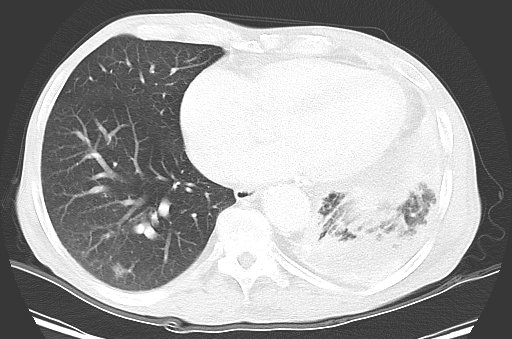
Chest CT, contrast-enhanced, axial slice, lung window.
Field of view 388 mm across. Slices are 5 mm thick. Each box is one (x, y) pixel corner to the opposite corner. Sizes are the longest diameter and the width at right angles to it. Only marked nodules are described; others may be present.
- Findings: There is a nodule in the right lung, posterior, close to the pleura, measuring about 1.4 x 1.3 cm.
- Position: It lies within (111, 262) to (128, 279).